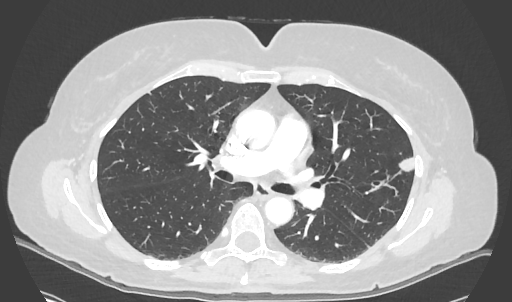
Chest CT, contrast-enhanced, whole-chest slice followed by magnified views.
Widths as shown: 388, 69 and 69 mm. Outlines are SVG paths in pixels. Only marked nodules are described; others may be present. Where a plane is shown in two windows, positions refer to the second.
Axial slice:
Solid lung nodule in the mid zone of the left lung, against the costal pleura, about 13 by 10 mm. Outline: M414 158L405 159L399 166L405 171H409L413 169Z.
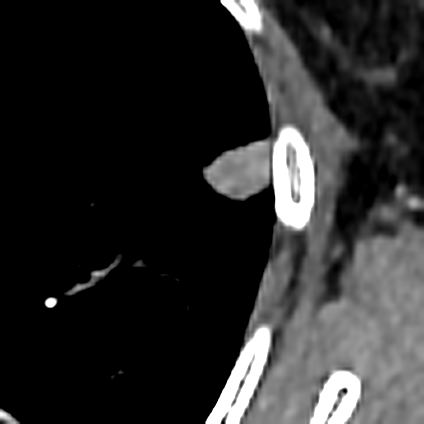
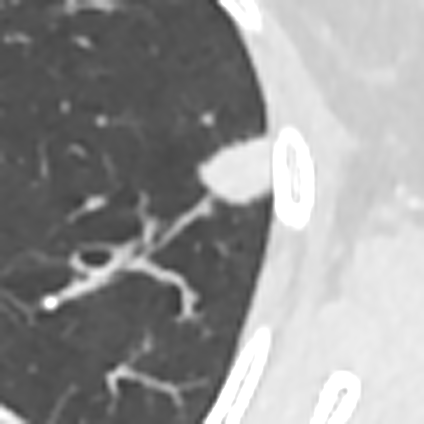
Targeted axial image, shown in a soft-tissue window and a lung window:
This slice shows a solid lung nodule of about 13 by 10 mm in the left mid zone, abutting the pleura. Its edge follows M273 141L230 145L201 179L231 204H248L274 187Z.
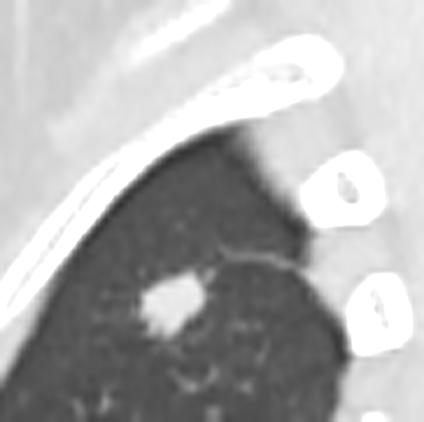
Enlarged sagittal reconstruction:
There is a solid lung nodule in the left mid zone, measuring about 12 by 10 mm. Outline: M202 277L168 276L148 284L143 302L150 327L164 337L188 328L204 300Z.
Impression: Solid lung nodule in the left mid zone. It measures 13 by 10 mm on its widest slice and 10 mm from top to bottom, volume about 660 mm³.